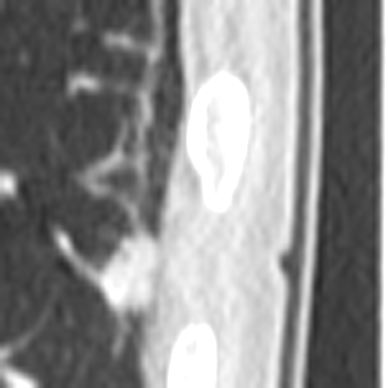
CT of the chest, enlarged sagittal reformatted image, lung window (level -550, width 1400 HU).
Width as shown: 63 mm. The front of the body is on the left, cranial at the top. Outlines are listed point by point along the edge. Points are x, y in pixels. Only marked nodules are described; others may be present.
Findings: This plane shows an ovoid solid nodule of about 13 x 10 mm in the lung. Its outline runs through (132, 234) (104, 267) (102, 287) (110, 306) (145, 313) (162, 252) (150, 235).
IMPRESSION: Solid nodule in the lung, 13 mm.